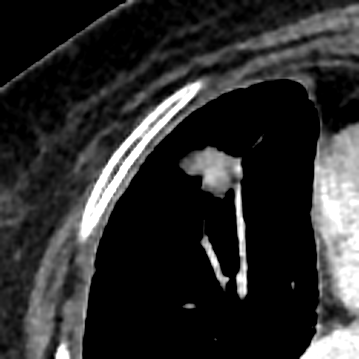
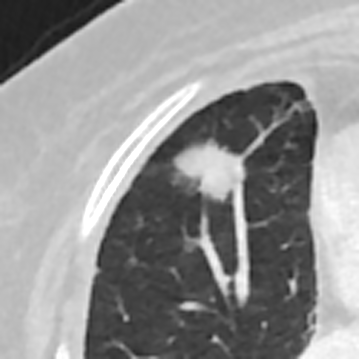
Chest CT, enlarged axial slice, shown in a soft-tissue window and a lung window.
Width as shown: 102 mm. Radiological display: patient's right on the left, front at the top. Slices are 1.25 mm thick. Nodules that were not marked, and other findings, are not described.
FINDINGS: A solid nodule is seen in the lung, peripheral; it measures about 1.9 x 1.4 cm on this slice. It is of uniform soft-tissue density and hides the vessels within it. It is of soft-tissue attenuation, about 30 HU.
Conclusion: 1.9 cm solid nodule in the lung.